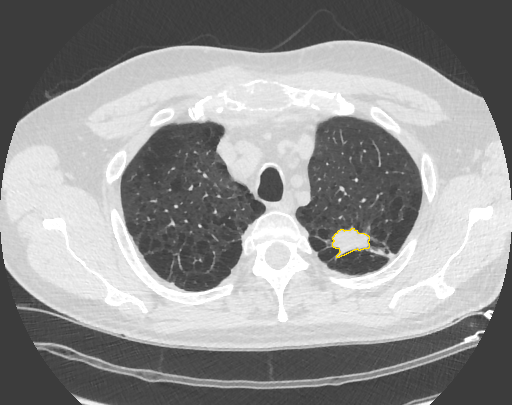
CT of the chest, axial image, lung window.
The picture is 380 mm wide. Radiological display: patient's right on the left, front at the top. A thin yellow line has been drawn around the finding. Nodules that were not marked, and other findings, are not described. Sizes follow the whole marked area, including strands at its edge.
A lobulated or irregular solid mass is seen in the left lung, posteriorly, peripheral; it measures about 27 by 21 mm on this slice. It is dense throughout, with no ground-glass part.